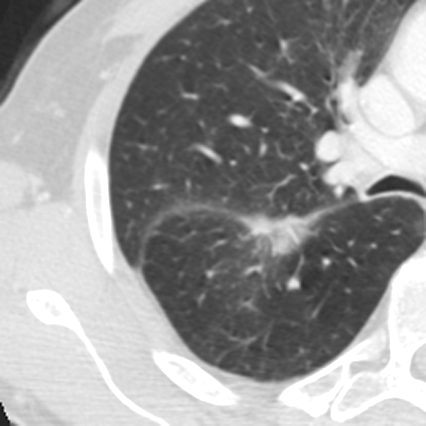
CT of the lungs, eight magnified axial slices from top to bottom, lung window settings.
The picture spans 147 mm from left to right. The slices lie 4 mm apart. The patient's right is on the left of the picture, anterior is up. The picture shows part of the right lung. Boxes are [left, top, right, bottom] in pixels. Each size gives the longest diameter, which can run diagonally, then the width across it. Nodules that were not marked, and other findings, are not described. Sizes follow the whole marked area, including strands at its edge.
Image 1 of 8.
Solid nodule in the right lung, about 22 x 12 mm. It lies within [249, 221, 313, 255].
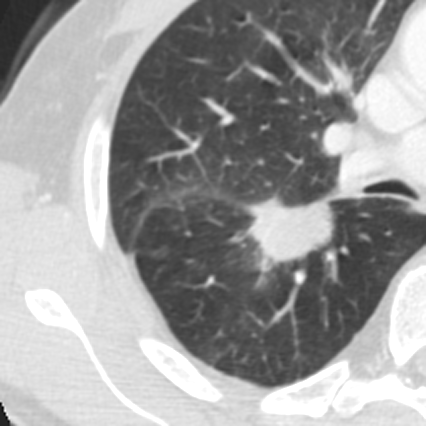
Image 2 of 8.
This slice shows a solid lung mass of about 30 x 28 mm in the right lung. Position: [249, 197, 332, 263].
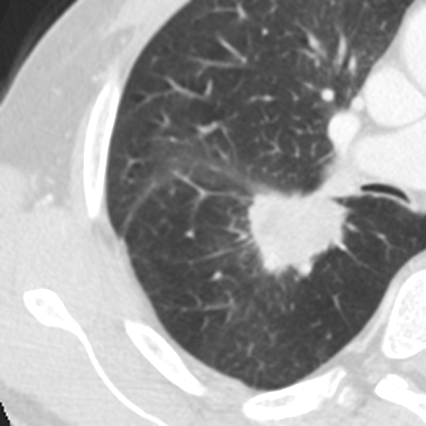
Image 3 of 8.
A solid lung mass is seen in the right lung; it measures about 35 x 26 mm on this slice. It lies within [250, 193, 350, 267].
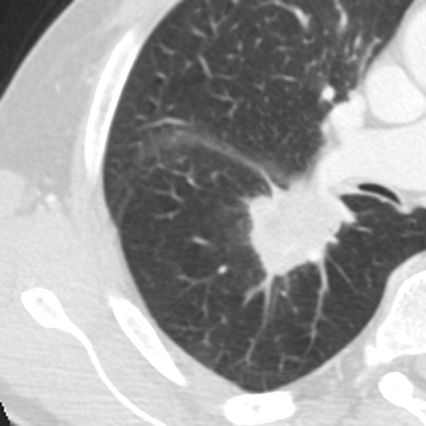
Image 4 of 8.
Solid lung mass in the right lung, about 34 x 32 mm. It lies within [250, 183, 340, 275].
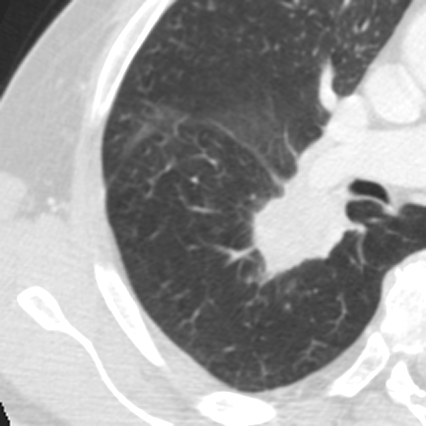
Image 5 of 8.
This slice shows a solid lung mass of about 38 x 27 mm in the right lung. Position: [258, 189, 350, 276].
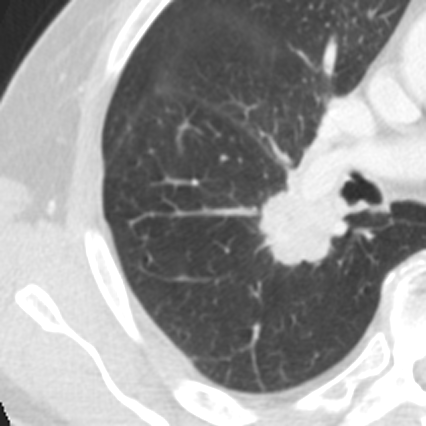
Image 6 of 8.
There is a solid nodule in the right lung, measuring about 29 x 27 mm. Its bounding box is [262, 193, 338, 263].
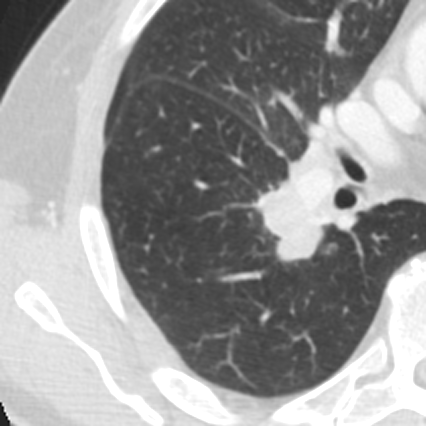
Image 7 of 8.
A solid nodule is seen in the right lung; it measures about 29 x 23 mm on this slice. It lies within [257, 181, 320, 263].
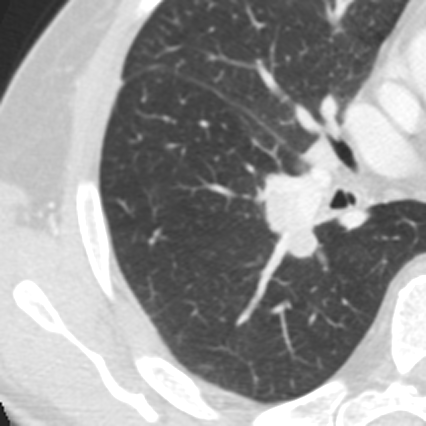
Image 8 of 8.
There is a solid nodule in the right lung, measuring about 28 x 13 mm. Its bounding box is [262, 188, 315, 255].
Conclusion: Solid lung mass in the right lung, up to 38 mm on these images.